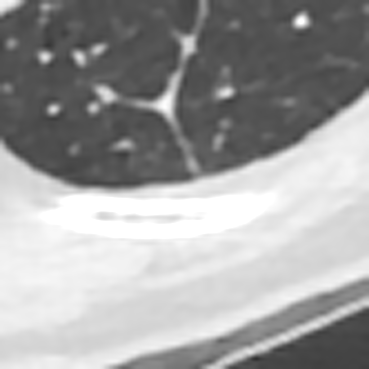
Chest CT, axial slice, magnified, lung window (level -600, width 1500 HU).
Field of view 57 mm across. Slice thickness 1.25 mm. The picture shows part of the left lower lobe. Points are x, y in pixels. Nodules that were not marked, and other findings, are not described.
FINDINGS: There is a nodule in the left lower lobe, measuring about 4 mm. It lies at (109, 97).